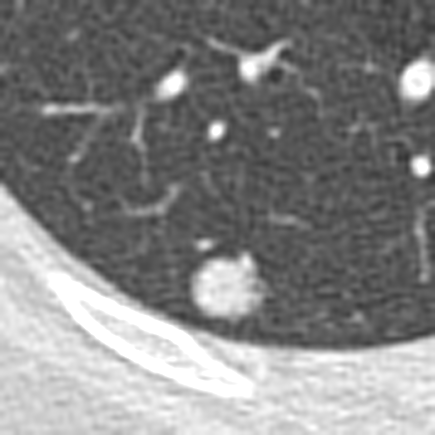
CT of the chest, axial slice, magnified, lung window settings.
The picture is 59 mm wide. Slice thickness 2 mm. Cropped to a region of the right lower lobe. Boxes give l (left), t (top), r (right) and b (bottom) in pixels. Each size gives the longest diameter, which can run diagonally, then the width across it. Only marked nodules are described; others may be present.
- Findings: This slice shows a rounded solid pulmonary nodule of about 10 x 9 mm in the right lower lobe.
- Appearance: It is of uniform soft-tissue density and hides the vessels within it.
- Position: l=196, t=259, r=266, b=326.